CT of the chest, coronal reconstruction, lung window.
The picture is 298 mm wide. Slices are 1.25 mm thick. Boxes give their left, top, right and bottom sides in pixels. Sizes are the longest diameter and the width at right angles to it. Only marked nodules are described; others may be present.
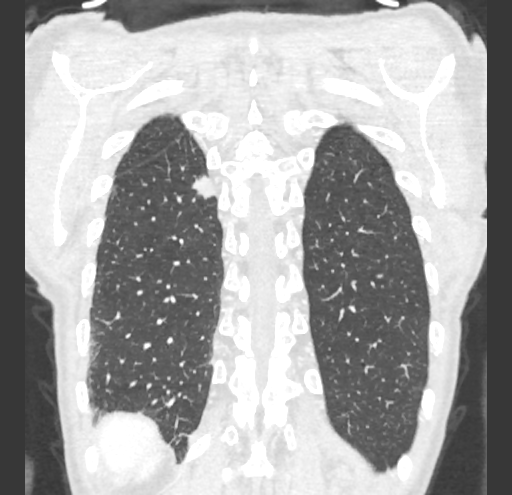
Findings: A solid nodule is seen in the right lung; it measures about 14 by 11 mm on this plane. It is dense throughout, with no ground-glass part. Position: left=193, top=177, right=214, bottom=195.
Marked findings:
Right lung: solid nodule, 14 mm.